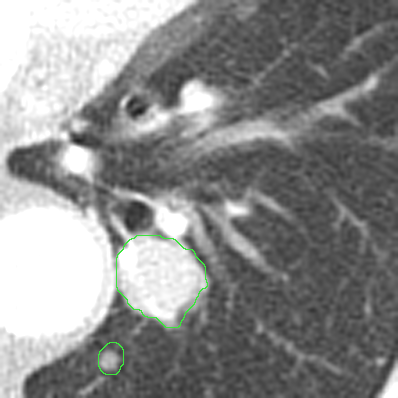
CT of the chest, axial image, magnified, lung window settings.
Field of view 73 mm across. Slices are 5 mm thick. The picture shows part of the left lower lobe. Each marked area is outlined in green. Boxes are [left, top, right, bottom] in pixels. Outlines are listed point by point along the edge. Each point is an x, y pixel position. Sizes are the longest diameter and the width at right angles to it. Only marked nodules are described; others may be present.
{"findings": "There are two pulmonary nodules on this slice. (1) 0.5 x 0.4 cm pulmonary nodule in the left lung, within [100, 344, 121, 372]. (2) Solid pulmonary nodule, 1.8 x 1.6 cm, in the left lower lobe, outline 137,237 119,255 119,289 145,314 177,325 205,285 203,267 191,251 172,240.", "impression": "Two pulmonary nodules, the largest 1.8 cm on this slice."}